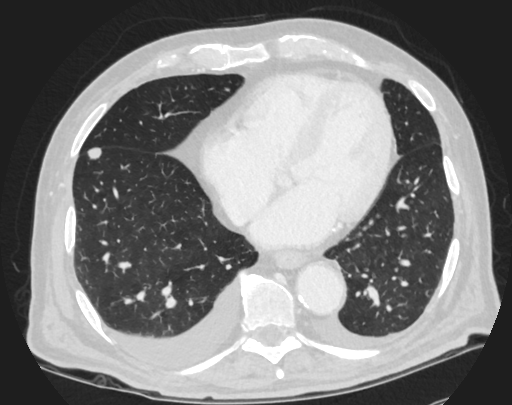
Thoracic CT, an overview slice, then enlarged views.
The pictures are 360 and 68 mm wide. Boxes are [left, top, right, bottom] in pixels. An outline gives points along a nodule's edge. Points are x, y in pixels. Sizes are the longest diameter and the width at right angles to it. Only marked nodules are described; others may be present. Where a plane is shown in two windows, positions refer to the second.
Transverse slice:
There is a solid nodule in the basal zone of the right lung, peripheral, measuring about 9 mm. Its bounding box is [89, 148, 101, 158].
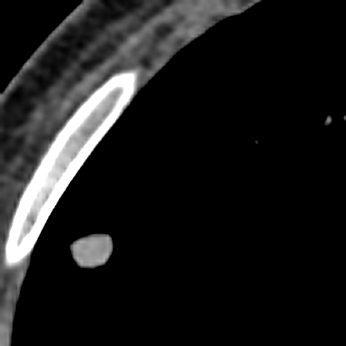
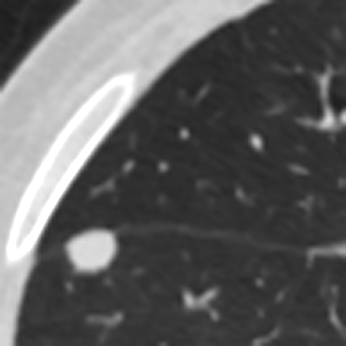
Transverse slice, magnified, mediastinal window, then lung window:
This slice shows a solid nodule of about 9 mm in the right basal lung, peripheral. It is of uniform soft-tissue density and hides the vessels within it. Distance to the pleura is about 6 mm. Its edge follows 91,232 75,241 73,256 82,269 101,270 117,246 112,236.
Impression: Solid nodule in the right basal zone, up to 9 mm on these images.